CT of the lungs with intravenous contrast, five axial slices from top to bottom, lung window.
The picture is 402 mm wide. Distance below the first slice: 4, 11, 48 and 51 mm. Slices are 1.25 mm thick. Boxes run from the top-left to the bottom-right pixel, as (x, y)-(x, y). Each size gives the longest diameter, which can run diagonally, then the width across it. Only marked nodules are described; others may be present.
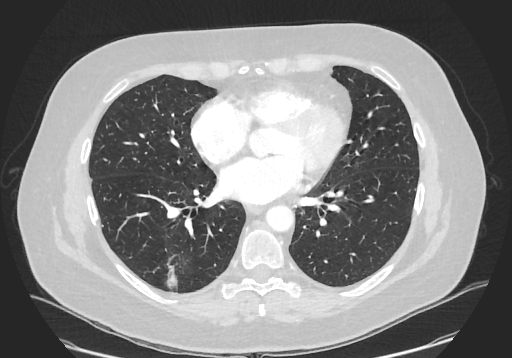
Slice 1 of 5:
Solid nodule in the right lung, posteriorly, about 13 by 9 mm. Its bounding box is (167, 273)-(177, 288).
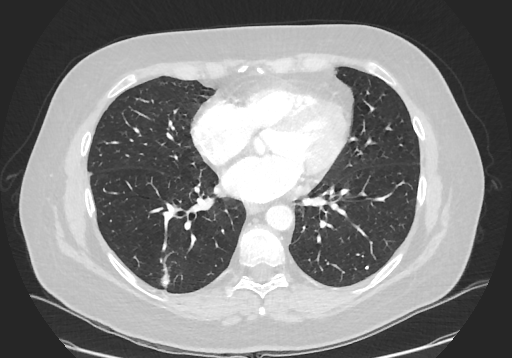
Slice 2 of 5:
There is a solid nodule in the right lung, posterior, measuring about 12 by 6 mm. It lies within (163, 273)-(169, 287).
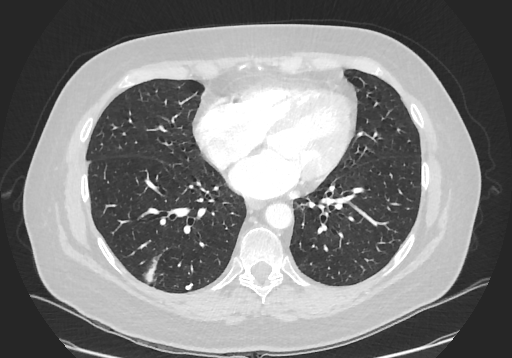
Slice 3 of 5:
A solid nodule is seen in the right lung, posteriorly; it measures about 14 by 6 mm on this slice. Location on the image: (147, 265)-(155, 282).
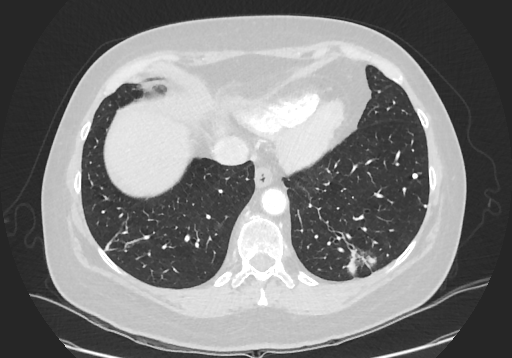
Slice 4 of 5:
Two nodules are seen on this slice. (1) Solid nodule, 14 by 6 mm, in the left lower lobe, posteriorly, within (349, 258)-(357, 275). (2) 7 by 5 mm solid nodule in the left lower lobe, posterior, within (367, 258)-(376, 263).
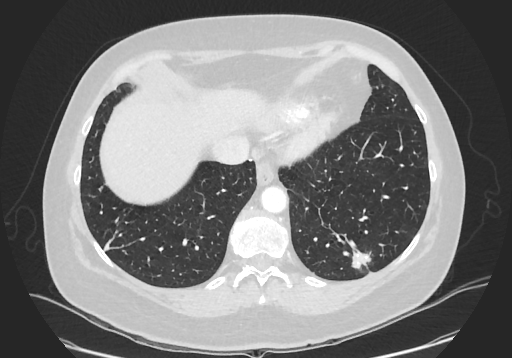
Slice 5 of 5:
There is a solid nodule in the left lower lobe, posterior, measuring about 15 by 13 mm. Its bounding box is (353, 251)-(370, 268).
Conclusion: These slices show multiple nodules in both lungs.